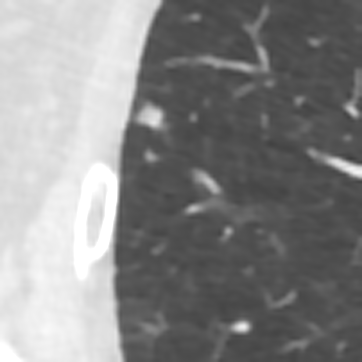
Chest CT, transverse slice, magnified, lung window (level -600, width 1500 HU).
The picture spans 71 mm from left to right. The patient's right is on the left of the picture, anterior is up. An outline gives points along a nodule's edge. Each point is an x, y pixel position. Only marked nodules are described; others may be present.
FINDINGS: A solid nodule is seen in the lung; it measures about 5 mm on this slice. Its edge follows (144, 108) (138, 120) (158, 128) (160, 113).